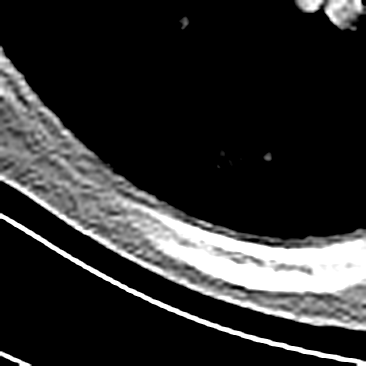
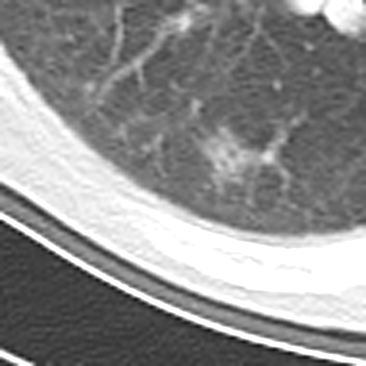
Thoracic CT, enlarged axial slice, shown in a soft-tissue window and a lung window.
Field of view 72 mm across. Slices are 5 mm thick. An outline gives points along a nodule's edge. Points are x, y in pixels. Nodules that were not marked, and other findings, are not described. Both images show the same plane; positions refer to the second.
On this image: This slice shows a nodule of about 14 x 13 mm in the lung, subpleural. Its edge follows (220, 124) (197, 144) (197, 156) (217, 191) (234, 192) (261, 170) (265, 153) (244, 146) (227, 125).
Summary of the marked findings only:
14 mm nodule in the lung.